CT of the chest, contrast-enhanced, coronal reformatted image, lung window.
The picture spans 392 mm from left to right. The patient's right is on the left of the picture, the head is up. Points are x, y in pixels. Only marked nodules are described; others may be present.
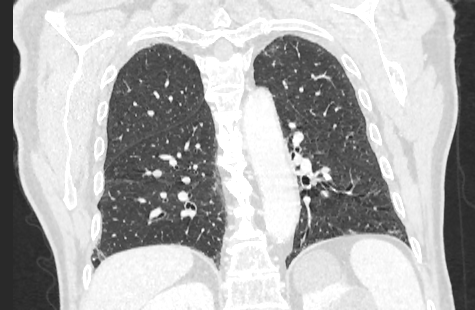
This plane shows a solid nodule of about 6 mm in the right lung. It lies at (157, 173).